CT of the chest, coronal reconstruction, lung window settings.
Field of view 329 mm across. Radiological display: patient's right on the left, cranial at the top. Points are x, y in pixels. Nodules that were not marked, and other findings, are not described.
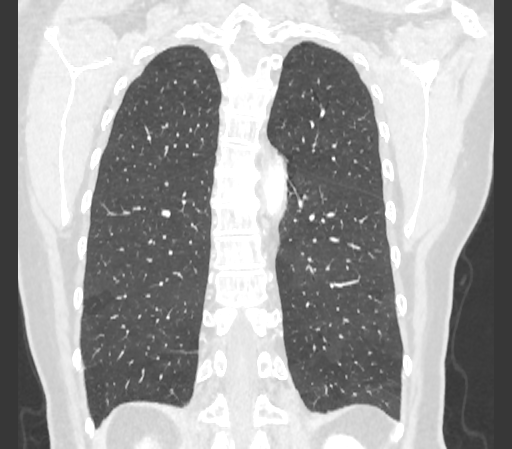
Description: A nodule is seen in the right mid lung; it measures about 4 mm on this plane. Location on the image: (167, 184).
Summary: Mid zone of the right lung: nodule, 4 mm.